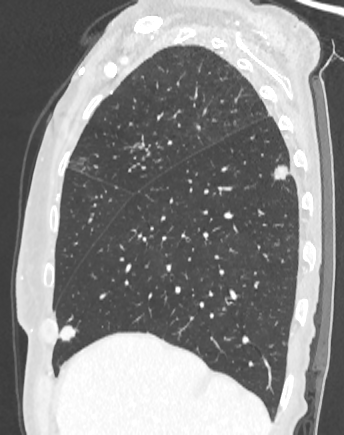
CT of the lungs with intravenous contrast, sagittal reconstruction, lung window (level -600, width 1600 HU).
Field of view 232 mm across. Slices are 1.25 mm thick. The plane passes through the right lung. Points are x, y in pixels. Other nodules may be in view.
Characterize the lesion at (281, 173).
Solid lung nodule in the right lung, posterior, about 12 x 10 mm.
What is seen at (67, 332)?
Solid lung nodule in the right lung, anteriorly, about 12 x 10 mm. It is dense throughout, with no ground-glass part.